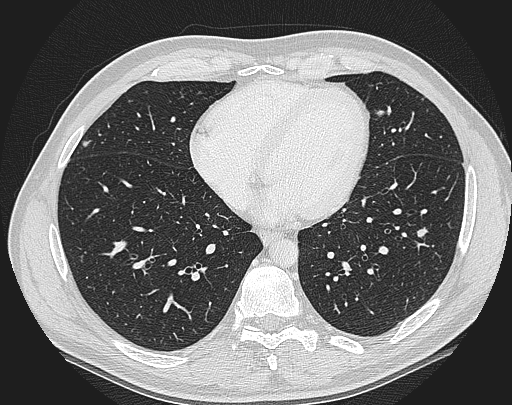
Chest CT, contrast-enhanced, axial image, lung window (level -450, width 1500 HU).
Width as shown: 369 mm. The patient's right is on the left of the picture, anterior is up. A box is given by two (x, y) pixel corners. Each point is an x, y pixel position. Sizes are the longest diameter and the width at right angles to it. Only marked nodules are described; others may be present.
FINDINGS: This slice shows three pulmonary nodules. (1) Solid nodule, 0.5 x 0.4 cm, in the right lower zone, anterior, at (85, 145). (2) Nodule, 0.4 x 0.4 cm, in the left lower lung, anteriorly, within (378, 111)-(384, 116). (3) Nodule, 0.7 x 0.6 cm, in the lower zone of the left lung, surrounded by aerated lung, within (417, 230)-(426, 237).
Conclusion: Three pulmonary nodules in both lungs, the largest 0.7 cm on this slice.